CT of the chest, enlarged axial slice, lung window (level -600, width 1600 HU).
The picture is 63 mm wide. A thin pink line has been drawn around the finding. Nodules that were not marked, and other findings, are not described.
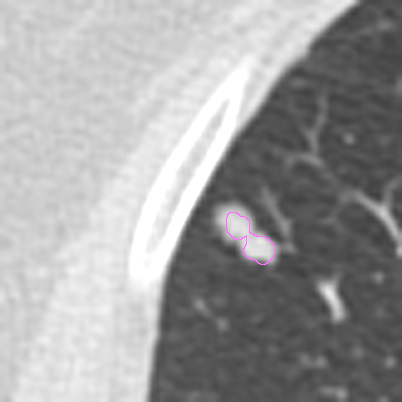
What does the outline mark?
A nodule is seen in the lung, subpleural; it measures about 9 by 4 mm on this slice.